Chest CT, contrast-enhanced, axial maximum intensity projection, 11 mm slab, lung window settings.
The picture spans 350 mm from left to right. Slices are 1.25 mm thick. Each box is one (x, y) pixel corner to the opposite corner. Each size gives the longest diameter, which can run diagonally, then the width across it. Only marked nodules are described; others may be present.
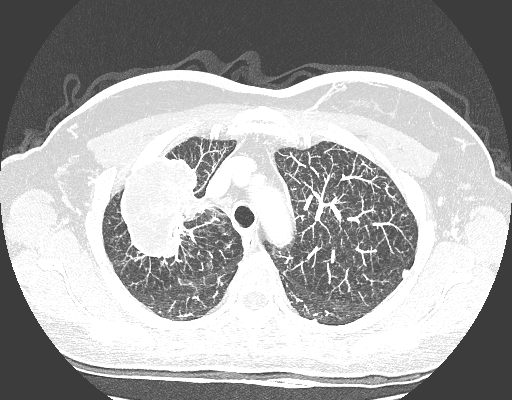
Solid mass in the right lung, about 71 x 64 mm. Location on the image: (121, 156) to (211, 258).